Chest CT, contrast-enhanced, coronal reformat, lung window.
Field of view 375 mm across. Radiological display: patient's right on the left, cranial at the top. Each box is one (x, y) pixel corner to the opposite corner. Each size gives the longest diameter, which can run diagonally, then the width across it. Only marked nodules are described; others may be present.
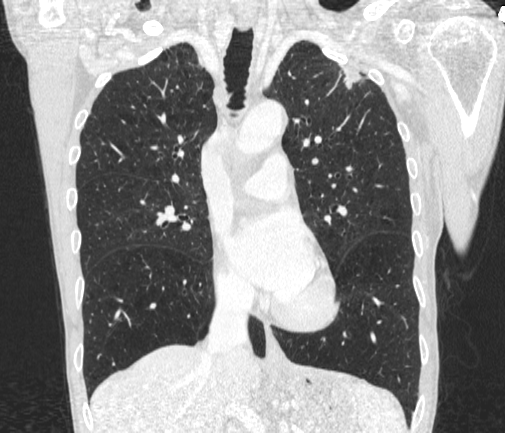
On this image: This plane shows a solid pulmonary nodule of about 2.0 x 1.7 cm in the left upper zone. It is of uniform soft-tissue density and hides the vessels within it. It lies within (340, 66) to (363, 88).
Summary: Upper zone of the left lung: solid pulmonary nodule, 2.0 cm.